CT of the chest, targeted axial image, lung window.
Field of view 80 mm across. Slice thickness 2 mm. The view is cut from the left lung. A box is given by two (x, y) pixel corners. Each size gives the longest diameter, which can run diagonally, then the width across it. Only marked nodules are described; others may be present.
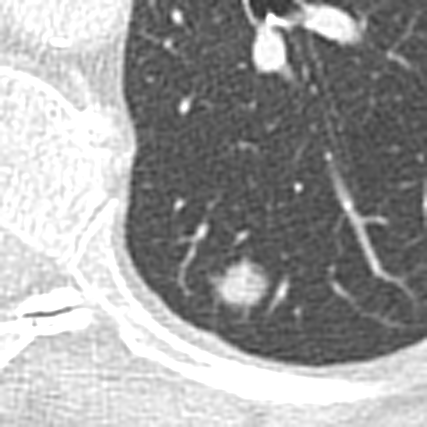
Findings: This slice shows a solid lung nodule of about 12 x 10 mm in the left lung, subpleural. It lies within (210, 260)-(273, 309).